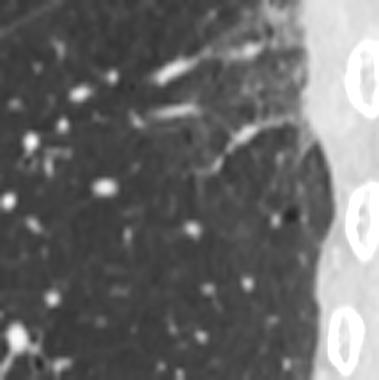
Thoracic CT, targeted sagittal reconstruction, lung window settings.
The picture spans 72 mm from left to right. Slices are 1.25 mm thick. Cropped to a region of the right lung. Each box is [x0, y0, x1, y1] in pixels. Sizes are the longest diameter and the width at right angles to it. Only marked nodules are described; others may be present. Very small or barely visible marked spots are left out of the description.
Description: This plane shows a solid pulmonary nodule of about 0.5 x 0.3 cm in the right lung. Its bounding box is [232, 127, 258, 141].